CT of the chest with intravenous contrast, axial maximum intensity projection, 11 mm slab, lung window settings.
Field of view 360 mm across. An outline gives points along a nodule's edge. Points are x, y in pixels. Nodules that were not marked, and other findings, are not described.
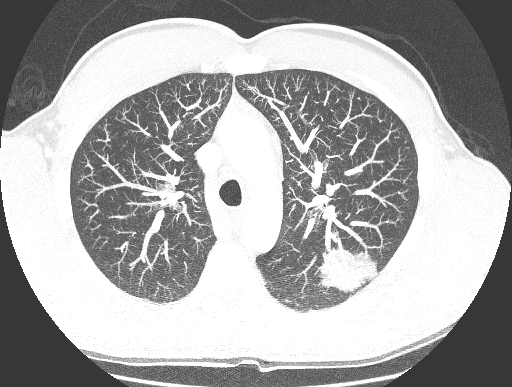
{"findings": "Lung mass in the left upper zone, posterior, about 45 by 38 mm.", "position": "Its outline runs through (341, 240) (321, 256) (318, 284) (325, 290) (346, 294) (358, 291) (369, 281) (377, 278) (380, 269) (368, 252) (352, 251).", "impression": "Lung mass in the left upper zone, 45 mm."}